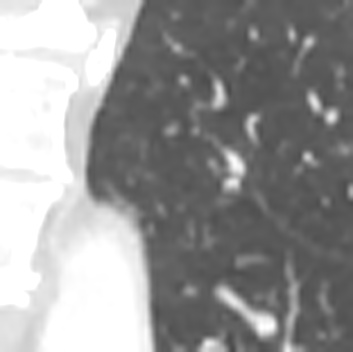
CT of the chest, enlarged coronal reconstruction, lung window (level -600, width 1600 HU).
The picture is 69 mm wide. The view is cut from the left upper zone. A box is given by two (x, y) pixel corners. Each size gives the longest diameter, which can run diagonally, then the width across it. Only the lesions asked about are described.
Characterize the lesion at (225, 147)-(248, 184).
Oval nodule in the left upper lung, about 8 by 4 mm.